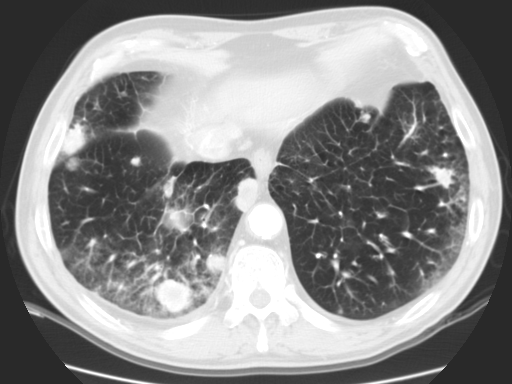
Thoracic CT, series of seven axial images, cranial to caudal, lung window (level -550, width 1400 HU).
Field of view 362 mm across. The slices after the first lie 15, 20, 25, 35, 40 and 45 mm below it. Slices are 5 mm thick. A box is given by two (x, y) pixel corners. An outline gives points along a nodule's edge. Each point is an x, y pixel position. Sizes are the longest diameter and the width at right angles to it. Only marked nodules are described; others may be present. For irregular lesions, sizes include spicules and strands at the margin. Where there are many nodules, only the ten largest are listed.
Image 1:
At least 11 nodules are seen on this slice. (1) Irregular mass or group of merging nodules, 34 x 16 mm, in the right basal lung, in contact with the chest wall pleura, within (61, 123)-(85, 170). (2) 8 mm nodule in the right basal zone, surrounded by aerated lung, within (131, 156)-(140, 166). (3) Nodule, 17 x 8 mm, in the right basal zone, away from the chest wall, within (165, 176)-(177, 198). (4) 29 x 22 mm solid nodule in the right lower zone, posterior, within (156, 281)-(195, 311). (5) 24 x 20 mm nodule in the basal zone of the right lung, surrounded by aerated lung, within (165, 204)-(193, 233). (6) Nodule, 12 x 8 mm, in the basal zone of the right lung, posterior, within (199, 285)-(213, 298). (7) Nodule, 16 x 14 mm, in the right basal zone, posteriorly, within (206, 254)-(225, 274). (8) Nodule, 24 x 15 mm, within (235, 178)-(257, 210). (9) 8 mm nodule in the left basal lung, anterior, within (360, 114)-(370, 125). (10) Nodule, 21 x 12 mm, in the left basal zone, within (427, 166)-(451, 187).
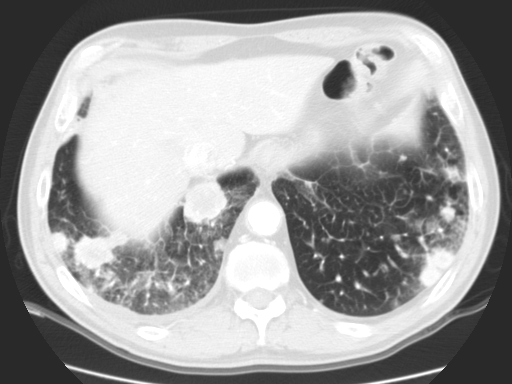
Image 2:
At least six lesions are seen on this slice. (1) 54 x 27 mm irregular mass or group of merging nodules in the right basal zone, posteriorly, within (53, 233)-(129, 269). (2) 35 x 30 mm lung mass in the right basal zone, within (183, 182)-(227, 225). (3) 10 x 6 mm nodule in the right basal lung, within (216, 238)-(226, 249). (4) Solid lesion, 32 x 18 mm, in the left basal zone, within (420, 248)-(454, 287). (5) Solid lesion, 14 x 12 mm, in the left basal zone, within (440, 205)-(457, 223). (6) Nodule, 14 x 12 mm, in the basal zone of the left lung, within (443, 166)-(460, 184).
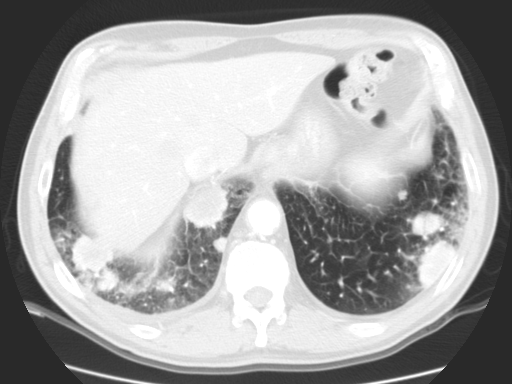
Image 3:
At least nine lesions are seen on this slice. (1) Solid lung mass, 42 x 30 mm, in the basal zone of the right lung, posteriorly, within (73, 236)-(117, 290). (2) Irregular mass or group of merging nodules, 41 x 15 mm, in the right basal lung, posterior, within (116, 277)-(173, 296). (3) 6 mm cluster of touching nodules or irregular nodule in the basal zone of the right lung, posterior, within (167, 296)-(174, 303). (4) Lung mass, 33 x 28 mm, in the basal zone of the right lung, within (185, 187)-(228, 228). (5) 12 x 10 mm nodule in the right basal zone, within (213, 237)-(225, 252). (6) 8 x 6 mm nodule in the left basal zone, within (398, 190)-(407, 199). (7) 23 x 18 mm solid lesion in the left basal zone, within (413, 211)-(444, 233). (8) Solid lesion, 38 x 22 mm, in the basal zone of the left lung, within (418, 240)-(455, 287). (9) Nodule, 5 mm, in the left basal lung, at (434, 202).
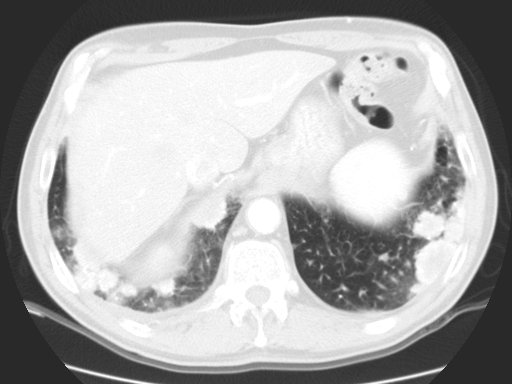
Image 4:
This slice shows at least seven lesions. (1) 6 mm nodule in the right basal lung, within (55, 226)-(62, 235). (2) Solid lung mass, 40 x 25 mm, in the right basal zone, posteriorly, within (72, 243)-(118, 290). (3) 22 x 12 mm irregular nodule or cluster of touching nodules in the basal zone of the right lung, posterior, within (107, 283)-(135, 302). (4) 17 x 12 mm solid nodule in the right basal zone, posteriorly, within (151, 279)-(174, 296). (5) Nodule, 27 x 20 mm, in the basal zone of the right lung, within (195, 194)-(226, 228). (6) 7 x 5 mm nodule in the left basal zone, surrounded by aerated lung, within (379, 254)-(388, 260). (7) Group of merging nodules or irregular mass, 65 x 35 mm, in the left basal zone, within (410, 211)-(461, 292).
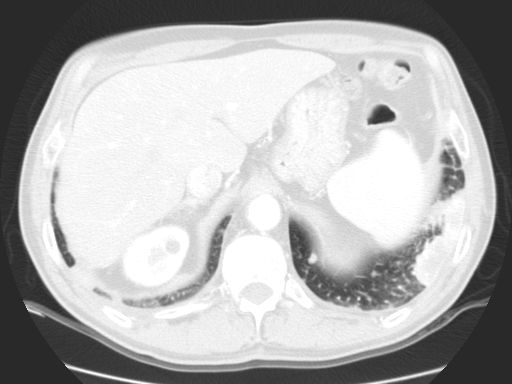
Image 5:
Six lesions are seen on this slice. (1) Nodule, 9 x 7 mm, in the basal zone of the left lung, within (308, 253)-(318, 263). (2) Nodule, 4 mm, in the basal zone of the left lung, posterior, surrounded by aerated lung, at (374, 275). (3) 5 x 3 mm nodule in the left basal lung, at (399, 262). (4) 73 x 26 mm solid lesion in the left basal lung, within (411, 188)-(464, 283). (5) 5 mm nodule in the left basal lung, subpleural, at (450, 187). (6) Nodule, 3 mm, in the left basal lung, peripheral, at (454, 177).
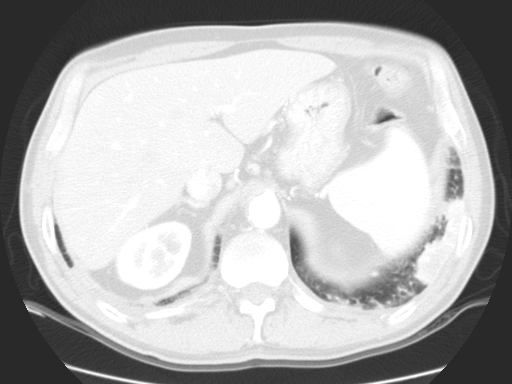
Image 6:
This slice shows at least three lesions. (1) 3 mm nodule in the basal zone of the left lung, posteriorly, peripheral, at (318, 287). (2) 4 mm nodule in the basal zone of the left lung, posteriorly, peripheral, at (411, 282). (3) 67 x 20 mm elongated opacity in the basal zone of the left lung, outline (462, 198) (453, 199) (445, 206) (443, 235) (427, 243) (418, 259) (418, 265) (413, 272) (413, 276) (423, 284) (426, 284) (453, 251) (458, 227) (463, 214).
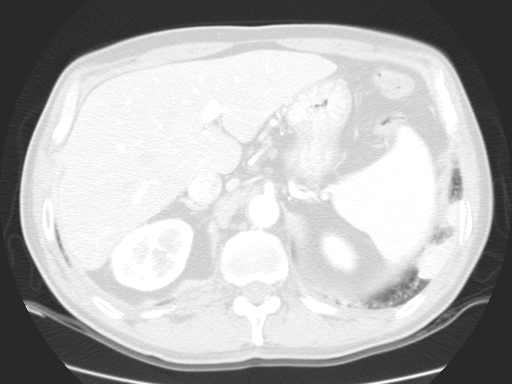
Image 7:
Elongated, band-like lesion in the left basal lung, about 64 x 18 mm. Its edge follows (460, 200) (447, 208) (442, 221) (442, 228) (452, 230) (453, 233) (444, 240) (431, 243) (418, 257) (416, 261) (417, 277) (420, 280) (429, 280) (445, 260) (457, 233).
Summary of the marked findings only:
These slices show multiple lesions in both lungs.